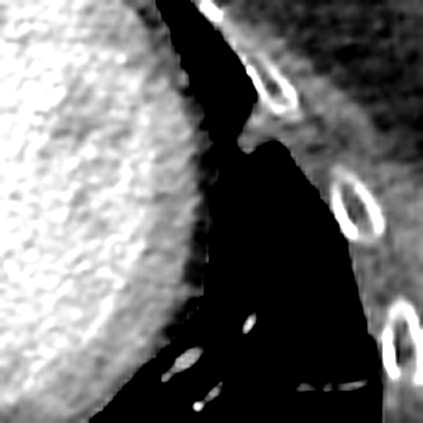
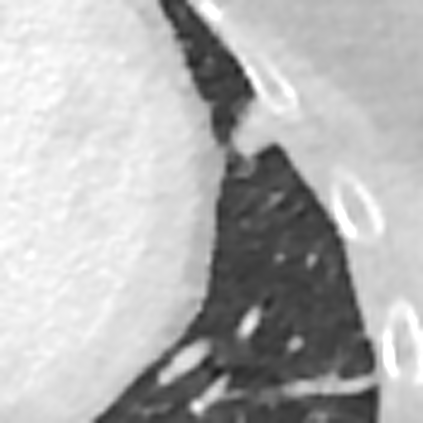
CT of the chest, transverse slice, magnified, shown in a soft-tissue window and a lung window.
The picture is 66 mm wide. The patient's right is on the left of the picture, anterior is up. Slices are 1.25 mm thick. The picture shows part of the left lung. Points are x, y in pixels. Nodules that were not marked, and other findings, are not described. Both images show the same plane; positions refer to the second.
- Findings: This slice shows an ovoid solid nodule of about 10 by 7 mm in the left lung, against the costal pleura.
- Appearance: It is of uniform soft-tissue density and hides the vessels within it.
- Position: (251, 134).
- Impression: Solid nodule in the left lung, mean diameter 8 mm.